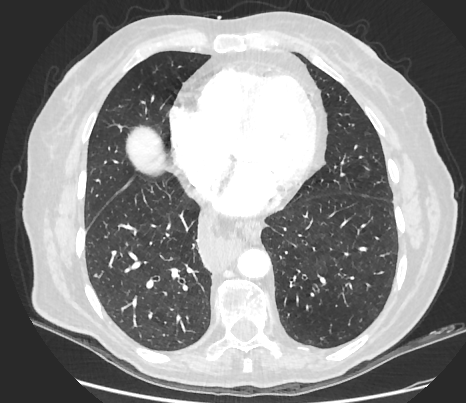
Thoracic CT with intravenous contrast, axial slice, lung window (level -550, width 1400 HU).
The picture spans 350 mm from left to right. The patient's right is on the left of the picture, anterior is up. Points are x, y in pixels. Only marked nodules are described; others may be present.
{"findings": "Nodule in the right lower zone, posteriorly, subpleural, about 4 mm.", "appearance": "It lies about 4 mm from the chest wall pleura.", "position": "(96, 275).", "impression": "Nodule in the right lower zone, 3 mm in average diameter."}